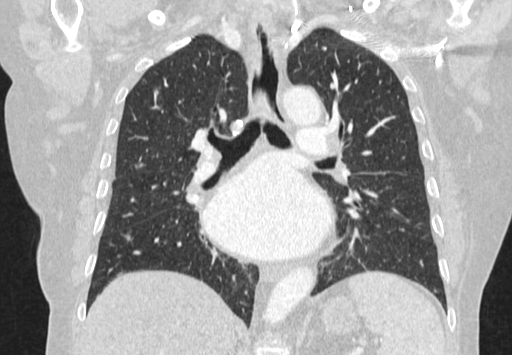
CT of the lungs, coronal reformat, lung window.
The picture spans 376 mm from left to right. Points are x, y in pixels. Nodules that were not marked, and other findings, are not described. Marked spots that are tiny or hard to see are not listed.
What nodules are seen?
At least two nodules are seen on this plane. (1) 0.5 x 0.4 cm part-solid nodule in the right lower lobe, at (128, 238). (2) 0.3 x 0.2 cm nodule in the upper zone of the left lung, at (325, 48).